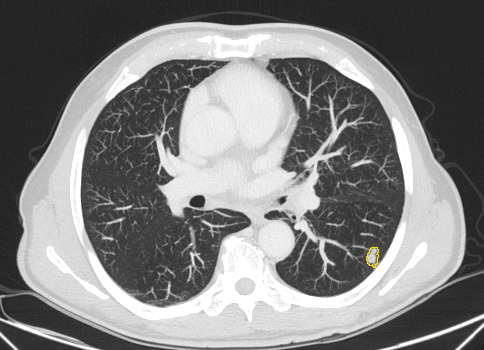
Chest CT, 9 mm axial MIP, lung window.
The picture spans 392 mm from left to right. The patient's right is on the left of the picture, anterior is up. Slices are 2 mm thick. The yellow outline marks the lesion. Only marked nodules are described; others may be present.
Findings: Solid nodule in the mid zone of the left lung, posterior, about 1.5 x 0.8 cm.
Summary: Solid nodule in the mid zone of the left lung, 1.5 cm.